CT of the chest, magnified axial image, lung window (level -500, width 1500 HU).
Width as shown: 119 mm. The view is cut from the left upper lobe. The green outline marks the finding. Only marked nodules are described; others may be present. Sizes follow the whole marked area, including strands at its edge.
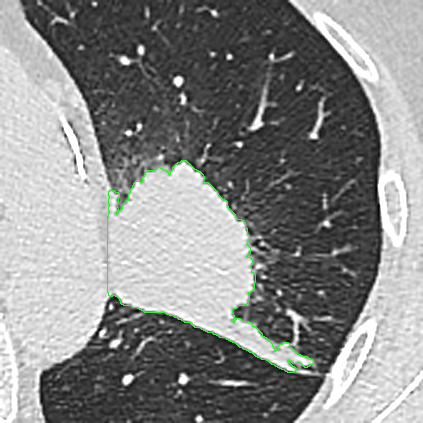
Irregularly shaped solid mass in the left upper lobe, about 7.4 x 4.2 cm. It is dense throughout, with no ground-glass part.